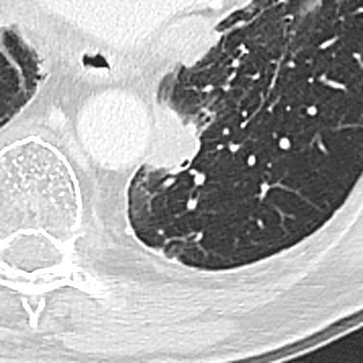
Chest CT, four enlarged axial slices from top to bottom, lung window (level -500, width 1500 HU).
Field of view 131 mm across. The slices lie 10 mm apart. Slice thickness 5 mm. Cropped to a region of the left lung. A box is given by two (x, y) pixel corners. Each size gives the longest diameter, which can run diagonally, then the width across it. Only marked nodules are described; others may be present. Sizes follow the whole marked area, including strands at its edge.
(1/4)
A solid lung nodule is seen in the left lung; it measures about 25 x 14 mm on this slice. Location on the image: (150, 104)-(189, 168).
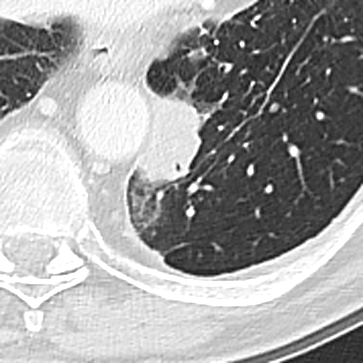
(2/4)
Two lesions are seen on this slice. (1) Solid mass, 30 x 26 mm, in the left lung, within (139, 94)-(205, 174). (2) 11 x 8 mm lung nodule in the left lung, within (188, 41)-(211, 66).
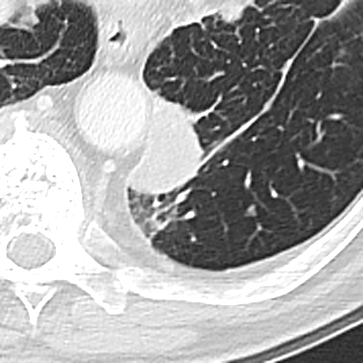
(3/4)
There is an irregular mass or group of merging nodules in the left lung, measuring about 39 x 29 mm. It is dense throughout, with no ground-glass part. Location on the image: (131, 88)-(203, 193).
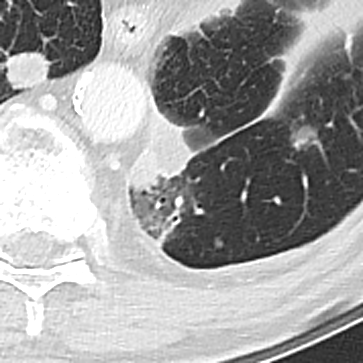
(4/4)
There are three pulmonary lesions on this slice. (1) Solid lung nodule, 13 x 12 mm, within (14, 55)-(48, 89). (2) 35 x 28 mm solid mass in the left lung, within (128, 100)-(209, 195). (3) 5 mm lung nodule in the left lung, close to the pleura, within (212, 237)-(223, 248).
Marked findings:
Multiple pulmonary lesions.